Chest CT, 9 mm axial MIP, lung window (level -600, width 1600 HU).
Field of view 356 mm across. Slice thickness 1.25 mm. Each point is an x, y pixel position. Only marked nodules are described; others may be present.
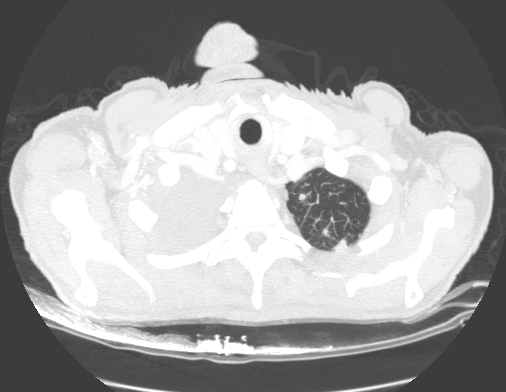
- Findings: This projection shows three pulmonary nodules. (1) 6 mm lung nodule in the left lung, at (302, 197). (2) Solid lung nodule, 6 x 4 mm, in the left lung, posteriorly, at (325, 232). (3) 18 x 13 mm solid lung nodule in the left lung, posteriorly, at (342, 249).